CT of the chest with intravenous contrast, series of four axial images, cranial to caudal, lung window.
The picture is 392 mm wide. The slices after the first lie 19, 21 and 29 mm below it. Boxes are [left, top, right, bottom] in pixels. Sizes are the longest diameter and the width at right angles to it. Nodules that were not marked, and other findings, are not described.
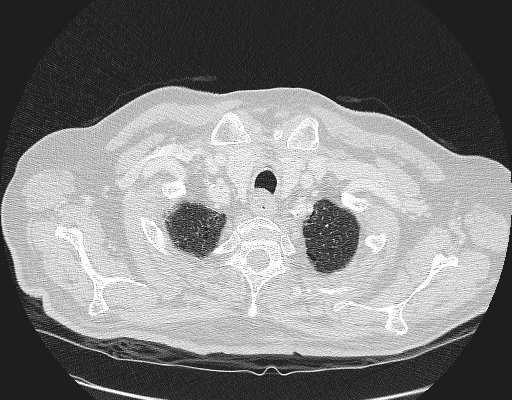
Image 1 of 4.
No marked nodule on this slice.
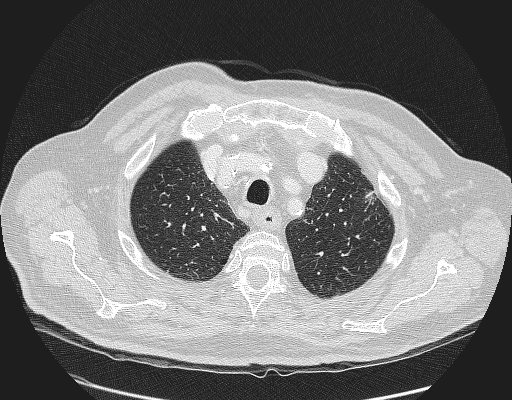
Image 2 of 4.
This slice shows a solid nodule of about 12 x 7 mm in the left lung. Location on the image: [366, 190, 375, 205].
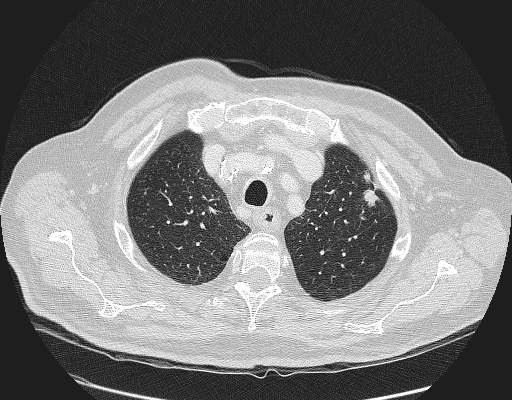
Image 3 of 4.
Two nodules are seen on this slice. (1) 8 x 6 mm solid nodule in the left lung, within [364, 173, 370, 182]. (2) Solid nodule, 14 x 11 mm, in the left lung, within [364, 189, 379, 207].
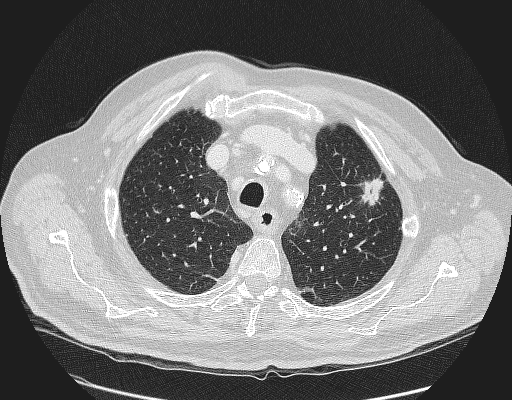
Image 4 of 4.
This slice shows a solid nodule of about 23 x 18 mm in the left lung, subpleural. It is of uniform soft-tissue density and hides the vessels within it. Distance to the pleura is about 2 mm. It lies within [361, 178, 384, 206].
Impression: These slices show multiple nodules in the left lung.